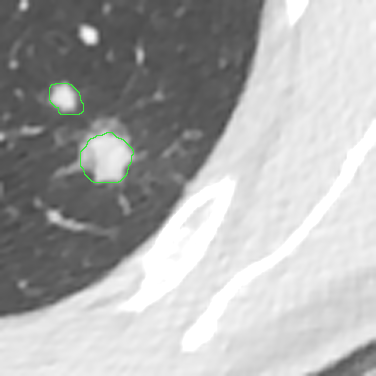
CT of the chest, magnified axial image, lung window (level -600, width 1600 HU).
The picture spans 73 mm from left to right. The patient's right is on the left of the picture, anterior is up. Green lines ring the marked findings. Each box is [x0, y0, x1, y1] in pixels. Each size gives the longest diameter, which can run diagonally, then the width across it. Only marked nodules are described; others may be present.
Two nodules are seen on this slice. (1) 0.7 x 0.5 cm nodule, away from the chest wall, within [51, 85, 81, 112]. (2) Solid nodule, 1.0 x 0.9 cm, within [82, 134, 131, 180].